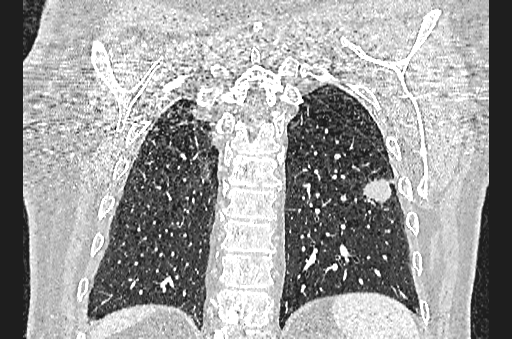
CT of the chest with intravenous contrast, coronal reformatted image, lung window (level -450, width 1500 HU).
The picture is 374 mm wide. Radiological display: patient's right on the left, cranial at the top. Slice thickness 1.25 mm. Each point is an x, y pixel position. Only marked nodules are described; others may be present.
There is a solid nodule in the left mid zone, measuring about 22 x 19 mm. It is of uniform soft-tissue density and hides the vessels within it. It lies at (379, 189).